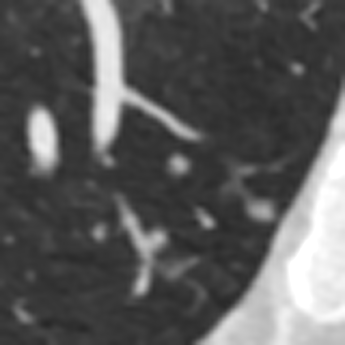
Chest CT, four enlarged axial slices from top to bottom, lung window.
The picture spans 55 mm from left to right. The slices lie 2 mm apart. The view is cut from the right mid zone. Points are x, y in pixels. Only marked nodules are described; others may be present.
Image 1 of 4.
Two nodules are seen on this slice. (1) 3 mm lung nodule in the right mid zone, at (177, 164). (2) Lung nodule, 3 mm, in the right lung, at (258, 214).
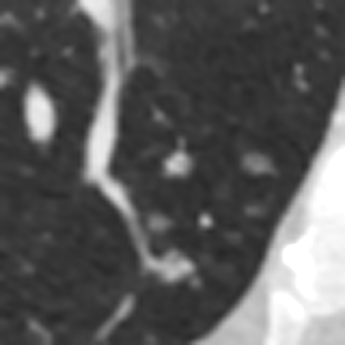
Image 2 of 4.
Two nodules are seen on this slice. (1) 6 mm lung nodule in the right lung, at (176, 270). (2) Lung nodule, 5 mm, in the right mid zone, at (177, 164).
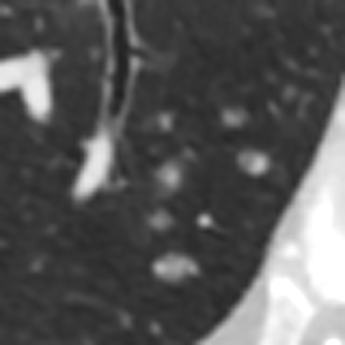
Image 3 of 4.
Four nodules are seen on this slice. (1) Lung nodule, 3 mm, in the right lung, at (166, 219). (2) 4 mm lung nodule in the right mid lung, at (172, 179). (3) Lung nodule, 6 by 4 mm, in the right lung, at (174, 267). (4) 4 mm lung nodule in the right lung, at (252, 164).
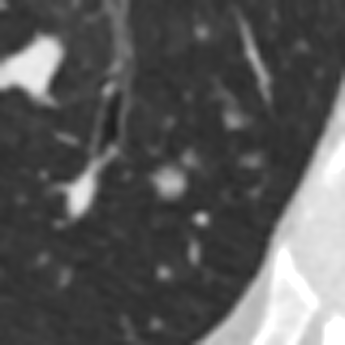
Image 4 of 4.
This slice shows three pulmonary nodules. (1) 6 mm lung nodule in the mid zone of the right lung, surrounded by aerated lung, at (170, 181). (2) 3 mm lung nodule in the right lung, at (230, 119). (3) 4 mm lung nodule in the right lung, at (250, 157).
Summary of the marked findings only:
These slices show multiple nodules in the right lung.